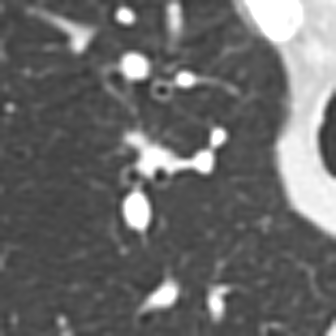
CT of the chest, series of five enlarged axial images, cranial to caudal, lung window settings.
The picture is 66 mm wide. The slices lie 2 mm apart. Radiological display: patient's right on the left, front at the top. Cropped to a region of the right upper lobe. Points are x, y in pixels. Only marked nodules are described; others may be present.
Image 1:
A solid lesion is seen in the right upper lobe; it measures about 0.6 x 0.4 cm on this slice. Location on the image: (140, 143).
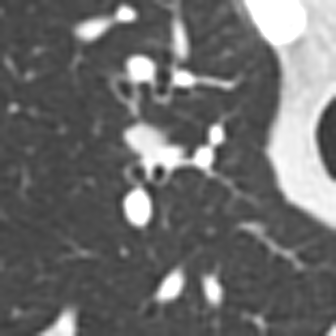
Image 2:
Solid lesion in the right upper lobe, about 0.9 x 0.7 cm. Location on the image: (144, 141).
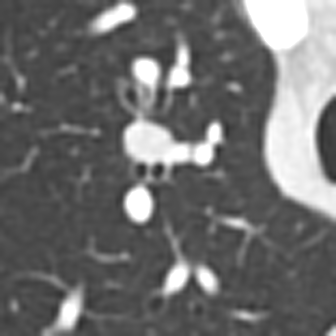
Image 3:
Solid lesion in the right upper lobe, surrounded by aerated lung, about 1.0 x 0.9 cm.
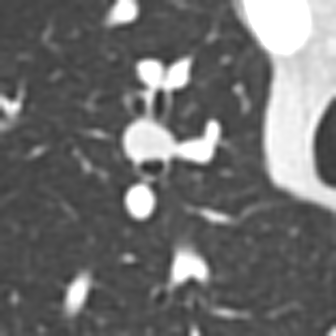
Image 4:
There is a solid lesion in the right upper lobe, away from the chest wall, measuring about 1.1 x 1.0 cm. It is dense throughout, with no ground-glass part.
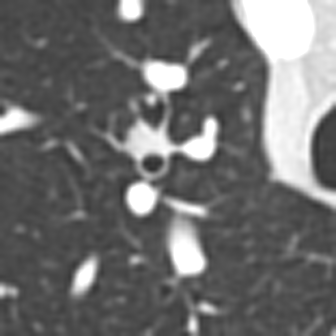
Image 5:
A solid lesion is seen in the right upper lobe, away from the chest wall; it measures about 1.1 x 0.9 cm on this slice.
Conclusion: Solid lesion in the right upper lobe, up to 1.1 cm on these images.